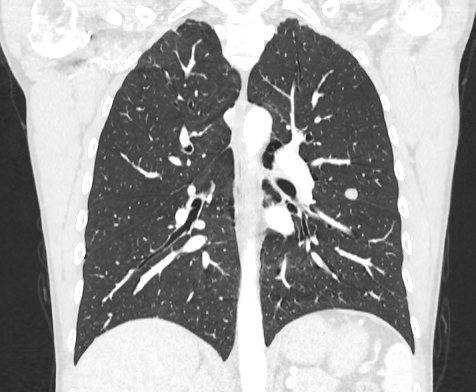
CT of the lungs, coronal reconstruction, lung window settings.
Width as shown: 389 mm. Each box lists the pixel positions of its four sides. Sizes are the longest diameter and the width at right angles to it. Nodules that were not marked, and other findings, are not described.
Solid nodule in the left mid zone, about 1.2 x 1.1 cm. Location on the image: left=346, top=188, right=357, bottom=200.